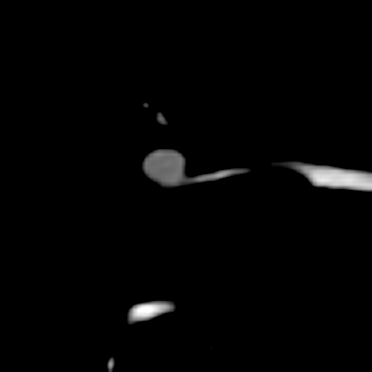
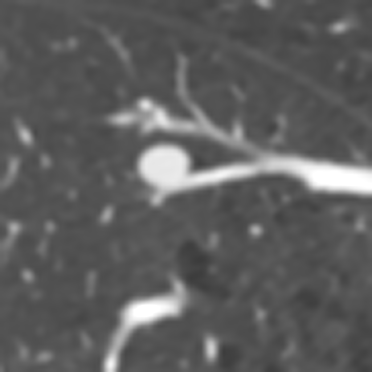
Thoracic CT, several views of one nodule.
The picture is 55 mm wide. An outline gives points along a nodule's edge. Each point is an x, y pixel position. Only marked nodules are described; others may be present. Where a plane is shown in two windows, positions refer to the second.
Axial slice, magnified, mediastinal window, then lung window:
There is an oval solid nodule in the lung, away from the chest wall, measuring about 8 by 6 mm. It is of uniform soft-tissue density and hides the vessels within it. Its outline runs through 191,157 180,147 152,152 143,162 144,182 181,183.
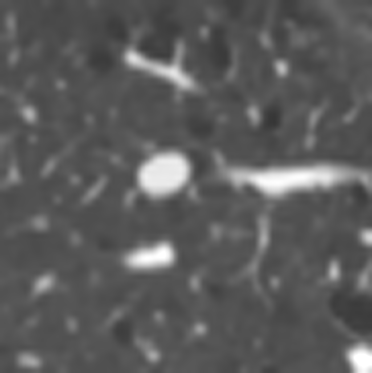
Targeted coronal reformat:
There is a solid nodule in the lung, measuring about 7 mm. Its edge follows 176,156 146,167 142,182 149,195 179,193 187,172.
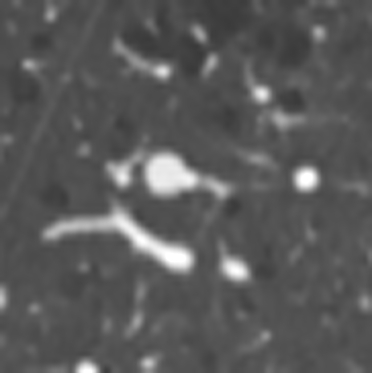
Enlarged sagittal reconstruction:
This plane shows a solid nodule of about 6 mm in the lung. Its edge follows 163,156 152,167 154,192 178,196 183,171.
Summary: Solid nodule in the lung. It measures 8 by 6 mm on its widest slice and 6 mm from top to bottom, volume about 130 mm³.